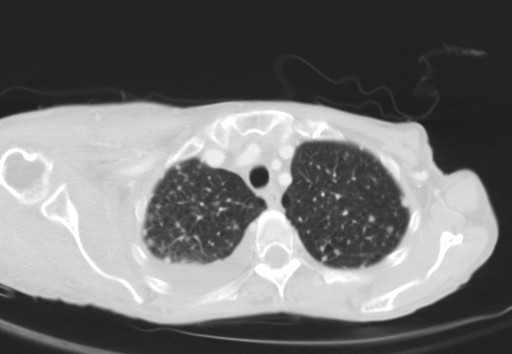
CT of the chest with intravenous contrast, axial slice, lung window (level -450, width 1500 HU).
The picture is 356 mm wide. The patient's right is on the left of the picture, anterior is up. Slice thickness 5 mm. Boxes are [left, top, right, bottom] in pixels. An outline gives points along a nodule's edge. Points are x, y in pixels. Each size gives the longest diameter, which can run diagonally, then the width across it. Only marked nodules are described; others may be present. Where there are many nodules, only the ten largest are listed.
{"findings": "This slice shows many nodules. (1) 7 x 5 mm pulmonary nodule in the right upper zone, within [148, 212, 154, 221]. (2) Irregular nodule or cluster of touching nodules, 8 x 6 mm, in the right upper zone, posteriorly, against the costal pleura, outline 145,241 148,247 151,247 161,253 164,251 163,247 154,249 153,248 155,242 152,239. (3) 6 x 4 mm pulmonary nodule in the upper zone of the right lung, posteriorly, within [163, 256, 170, 262]. (4) Pulmonary nodule, 7 x 4 mm, in the right upper zone, anterior, at (178, 167). (5) Pulmonary nodule, 9 x 5 mm, in the right upper lung, within [231, 219, 239, 228]. (6) Pulmonary nodule, 6 x 4 mm, in the left apical lung, posterior, within [321, 255, 328, 261]. (7) 6 x 4 mm pulmonary nodule in the upper zone of the left lung, posteriorly, close to the pleura, within [334, 249, 341, 255]. (8) Pulmonary nodule, 6 mm, in the left upper zone, away from the chest wall, within [369, 215, 376, 223]. (9) Pulmonary nodule, 5 mm, in the left upper lung, posterior, subpleural, within [387, 227, 393, 234]. (10) Pulmonary nodule, 8 x 5 mm, in the left upper zone, within [401, 198, 407, 208]."}